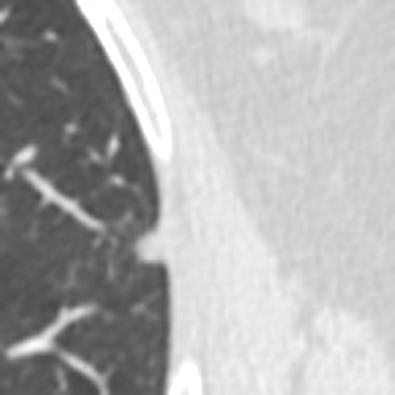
Chest CT, enlarged transverse slice, lung window (level -600, width 1600 HU).
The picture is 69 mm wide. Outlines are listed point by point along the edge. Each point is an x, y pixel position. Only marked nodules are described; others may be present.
Findings: There is a solid nodule in the lung, against the costal pleura, measuring about 0.8 x 0.6 cm. Outline: 160,226 143,233 133,248 144,265 159,265 165,259.